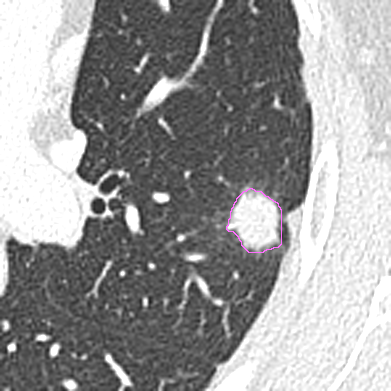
CT of the lungs, targeted axial image, lung window (level -600, width 1500 HU).
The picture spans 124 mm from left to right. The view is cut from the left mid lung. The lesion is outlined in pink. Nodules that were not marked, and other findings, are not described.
Description: A solid lung nodule is seen in the left mid zone, peripheral; it measures about 20 by 17 mm on this slice.
Conclusion: Solid lung nodule in the left mid zone, 20 mm.